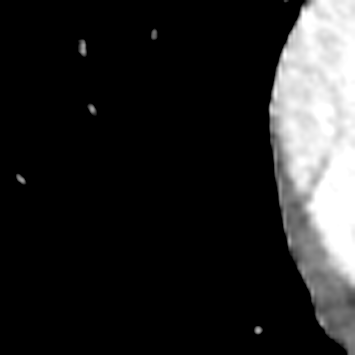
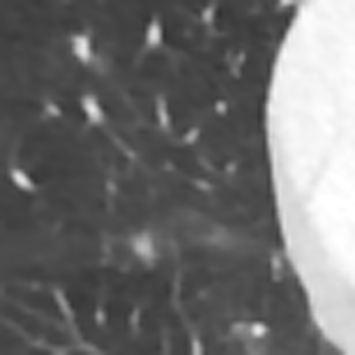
CT of the lungs, magnified axial slice, mediastinal window, then lung window.
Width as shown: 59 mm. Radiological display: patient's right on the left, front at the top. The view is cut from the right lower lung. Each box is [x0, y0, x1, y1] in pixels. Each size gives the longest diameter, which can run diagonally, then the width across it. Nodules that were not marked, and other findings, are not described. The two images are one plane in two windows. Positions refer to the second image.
FINDINGS: This slice shows a pulmonary nodule of about 6 x 4 mm in the right lower lung, surrounded by aerated lung. Location on the image: [131, 232, 156, 269].
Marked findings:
Right lower zone: pulmonary nodule, 6 mm.